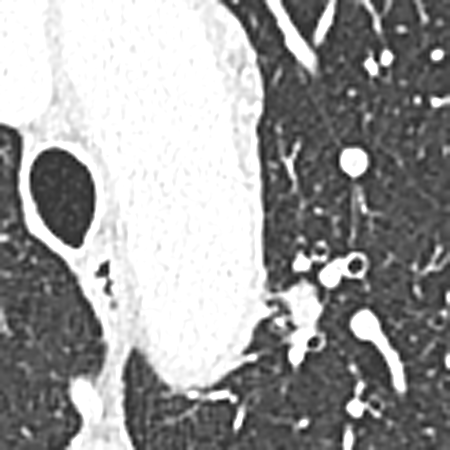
CT of the chest, four magnified axial slices from top to bottom, lung window settings.
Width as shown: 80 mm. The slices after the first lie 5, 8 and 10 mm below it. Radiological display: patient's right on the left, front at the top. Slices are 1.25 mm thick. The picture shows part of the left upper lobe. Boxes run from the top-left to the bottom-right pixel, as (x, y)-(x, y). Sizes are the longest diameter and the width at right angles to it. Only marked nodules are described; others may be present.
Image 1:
A solid nodule is seen in the left upper lobe; it measures about 0.8 x 0.6 cm on this slice. Its bounding box is (289, 285)-(321, 328).
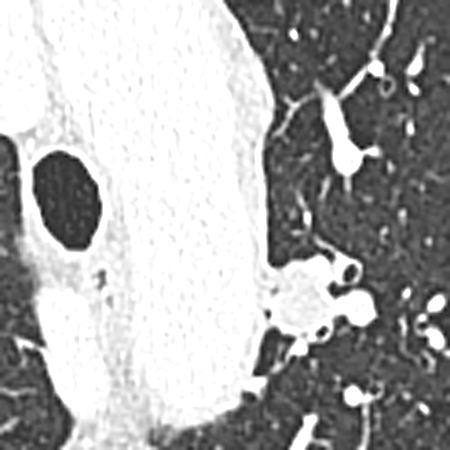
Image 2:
Solid nodule in the left upper lobe, against the mediastinum or hilum, about 1.3 x 1.1 cm. It is dense throughout, with no ground-glass part. Position: (274, 263)-(336, 332).
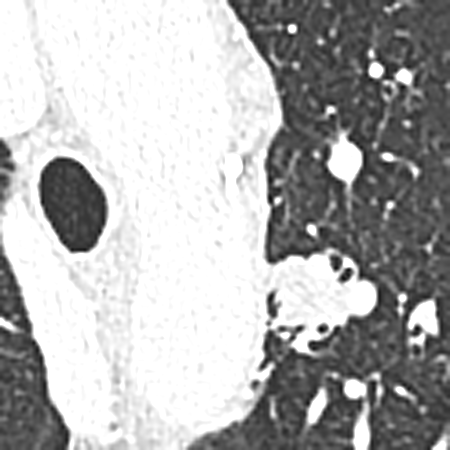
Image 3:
A solid nodule is seen in the left upper lobe, abutting the mediastinal or hilar structures; it measures about 1.5 x 1.4 cm on this slice. It lies within (278, 260)-(350, 332).
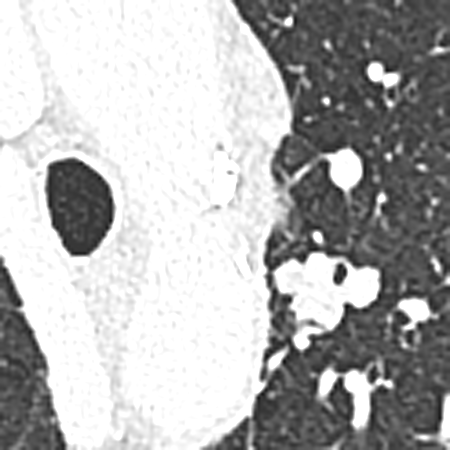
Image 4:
There is a solid nodule in the left upper lobe, measuring about 1.4 x 0.8 cm. Position: (278, 267)-(343, 328).
Conclusion: Solid nodule in the left upper lobe, up to 1.5 cm on these images.